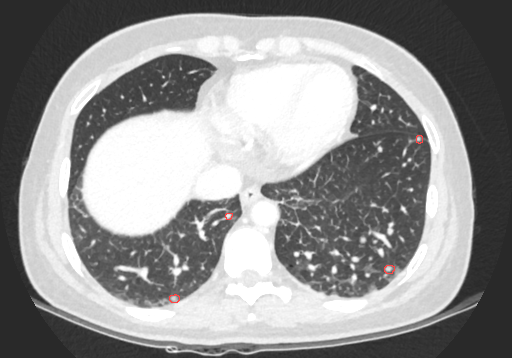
CT of the lungs with intravenous contrast, axial image, lung window (level -550, width 1400 HU).
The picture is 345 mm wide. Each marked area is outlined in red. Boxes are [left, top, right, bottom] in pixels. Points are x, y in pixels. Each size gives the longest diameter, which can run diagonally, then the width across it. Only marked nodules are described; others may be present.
This slice shows four pulmonary nodules. (1) 0.6 x 0.5 cm nodule in the lower zone of the right lung, posteriorly, against the costal pleura, within [170, 295, 178, 301]. (2) 0.4 x 0.3 cm nodule in the right lower lung, at (228, 216). (3) 0.6 x 0.5 cm nodule in the left lower zone, posterior, subpleural, within [385, 266, 393, 272]. (4) Nodule, 0.5 x 0.4 cm, in the left lower lung, peripheral, at (419, 139).